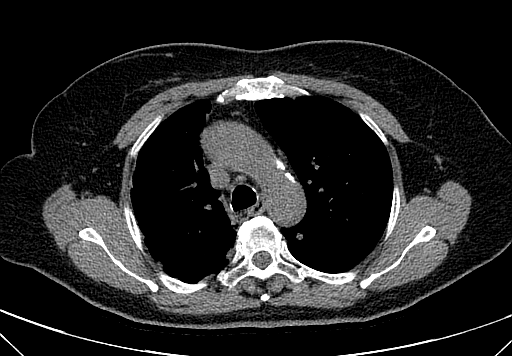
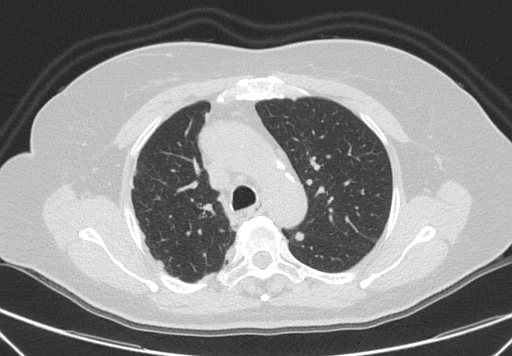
Chest CT, axial slice, shown in a soft-tissue window and a lung window.
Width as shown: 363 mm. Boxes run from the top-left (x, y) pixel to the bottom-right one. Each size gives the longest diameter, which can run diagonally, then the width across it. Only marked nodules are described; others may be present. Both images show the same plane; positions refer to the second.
- Findings: Solid nodule in the left upper lung, posteriorly, about 0.6 x 0.6 cm.
- Appearance: It is of uniform soft-tissue density and hides the vessels within it.
- Position: (296, 232) to (304, 241).
- Impression: Upper zone of the left lung: solid nodule, mean diameter 0.6 cm.